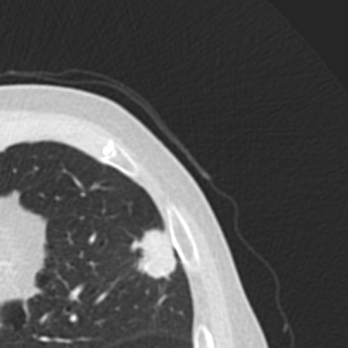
CT of the lungs, series of five magnified axial images, cranial to caudal, lung window (level -500, width 1500 HU).
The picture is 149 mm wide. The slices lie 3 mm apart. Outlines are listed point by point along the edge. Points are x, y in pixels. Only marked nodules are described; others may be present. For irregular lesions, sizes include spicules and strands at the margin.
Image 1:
A solid nodule is seen in the lung, abutting the pleura; it measures about 20 x 16 mm on this slice. It is of uniform soft-tissue density and hides the vessels within it. Its edge follows 166,231 164,234 150,232 146,234 142,241 145,257 140,265 155,277 166,275 174,267 174,258 170,248 172,242.
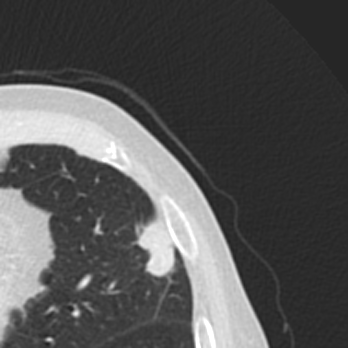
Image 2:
Solid nodule in the lung, abutting the pleura, about 24 x 15 mm. Outline: 160,219 147,227 140,238 141,245 151,251 151,260 147,268 153,273 163,273 172,264 172,249 163,222.
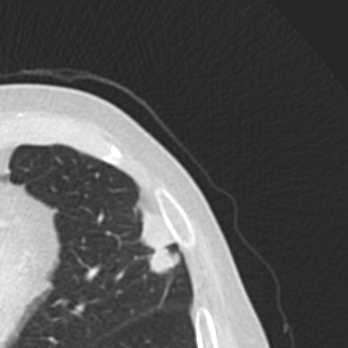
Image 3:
This slice shows a solid nodule of about 27 x 10 mm in the lung. Its edge follows 145,210 144,236 156,248 151,265 154,269 161,270 173,263 163,247 168,239 157,214 151,214.
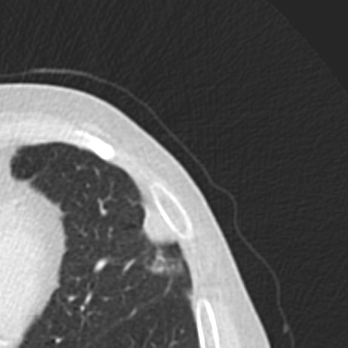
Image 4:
There is a solid nodule in the lung, measuring about 18 x 10 mm. It is larger on the slices above. Its outline runs through 147,206 145,208 147,214 144,225 147,232 157,238 166,235 173,238 161,214 156,209 150,210.
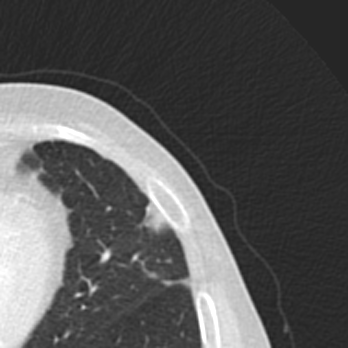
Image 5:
This slice shows a solid nodule of about 11 x 8 mm in the lung. It is larger on the slices above. Its outline runs through 151,205 149,211 151,219 148,224 155,227 166,225 165,218 154,205.
Summary: Solid nodule in the lung, up to 27 mm on these images.